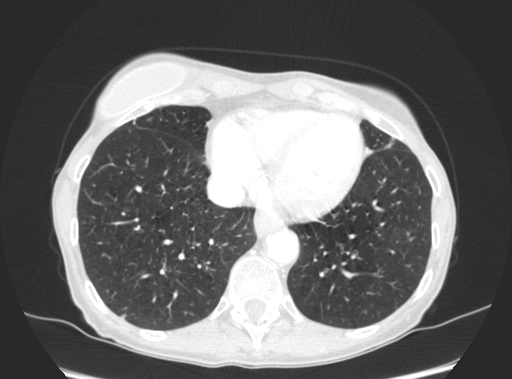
Chest CT with intravenous contrast, transverse slice at the level of the lower lung zones, lung window (level -550, width 1400 HU).
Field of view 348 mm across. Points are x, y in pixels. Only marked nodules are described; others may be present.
{"findings": "This slice shows a nodule of about 5 mm in the lower zone of the right lung, posterior, in contact with the chest wall pleura.", "position": "(123, 316).", "impression": "Nodule in the lower zone of the right lung, mean diameter 4 mm."}